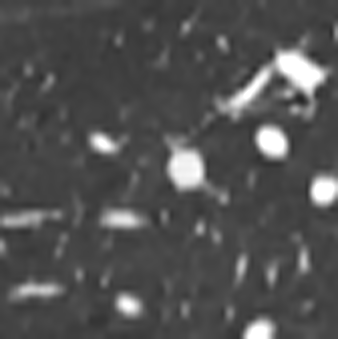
Chest CT, magnified coronal reformat, lung window.
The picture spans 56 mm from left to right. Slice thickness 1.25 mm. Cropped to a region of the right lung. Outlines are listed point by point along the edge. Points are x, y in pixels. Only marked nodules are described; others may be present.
Findings: A solid nodule is seen in the right lung; it measures about 7 mm on this plane. It is of uniform soft-tissue density and hides the vessels within it. Its outline runs through (176, 151) (170, 177) (180, 187) (198, 187) (203, 167) (197, 155).
Summary: Right lung: solid nodule, 6 mm in average diameter.